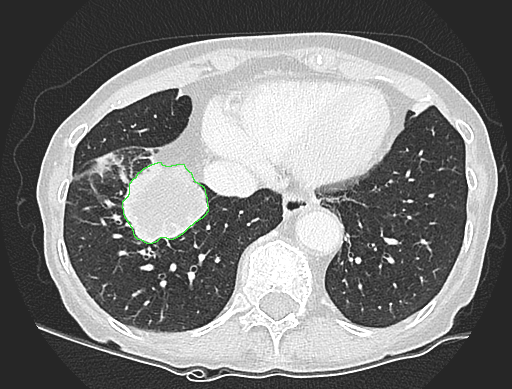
CT of the lungs, transverse slice, lung window settings.
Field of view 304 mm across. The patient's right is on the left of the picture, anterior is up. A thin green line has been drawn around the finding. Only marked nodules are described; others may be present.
FINDINGS: Solid mass in the lower zone of the right lung, about 51 by 47 mm.